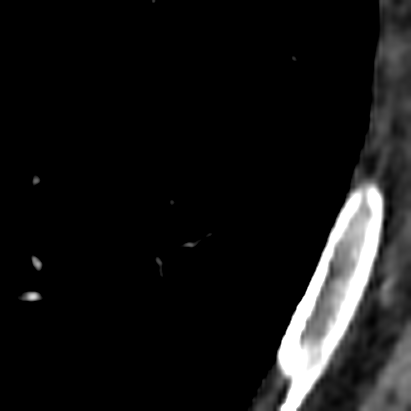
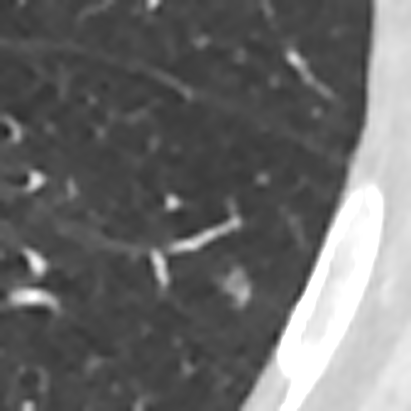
Chest CT, axial image, magnified, shown in a soft-tissue window and a lung window.
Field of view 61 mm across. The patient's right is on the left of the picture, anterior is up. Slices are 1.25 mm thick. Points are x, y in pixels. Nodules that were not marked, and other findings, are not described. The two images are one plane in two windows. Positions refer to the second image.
FINDINGS: There is a nodule in the lung, close to the pleura, measuring about 5 mm. Distance to the pleura is about 6 mm. It lies at (239, 286).
Conclusion: Nodule in the lung, mean diameter 5 mm.